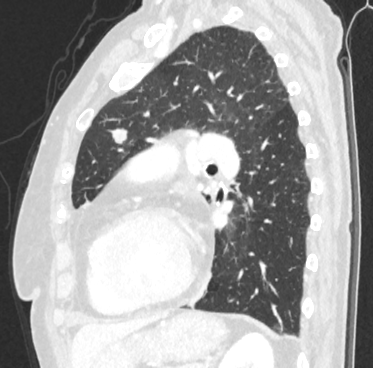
CT of the lungs, contrast-enhanced, sagittal reformatted image, lung window (level -550, width 1400 HU).
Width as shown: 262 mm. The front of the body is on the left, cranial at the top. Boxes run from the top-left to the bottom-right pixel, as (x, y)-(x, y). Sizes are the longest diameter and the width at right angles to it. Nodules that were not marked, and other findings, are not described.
A rounded solid nodule is seen in the upper lobe, anterior; it measures about 12 x 12 mm on this plane. Its bounding box is (112, 129)-(127, 143).